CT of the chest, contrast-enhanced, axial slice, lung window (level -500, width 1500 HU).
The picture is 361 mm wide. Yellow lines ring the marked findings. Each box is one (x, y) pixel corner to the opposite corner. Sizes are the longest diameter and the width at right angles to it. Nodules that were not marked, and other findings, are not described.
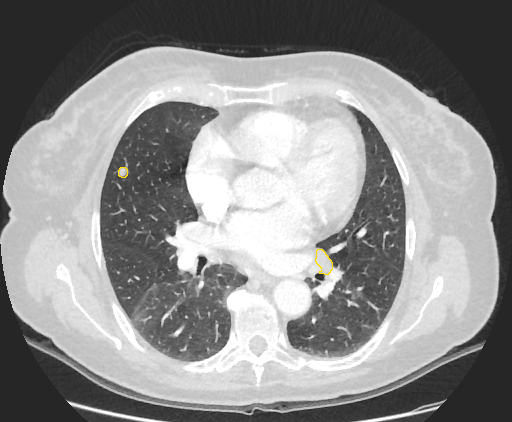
FINDINGS: Two nodules are seen on this slice. (1) 6 mm lung nodule in the mid zone of the right lung, anterior, peripheral, within (119, 168) to (126, 176). (2) 18 by 10 mm lung nodule in the left lung, within (316, 250) to (331, 273).
Impression: Multiple pulmonary nodules in both lungs, up to 18 mm here.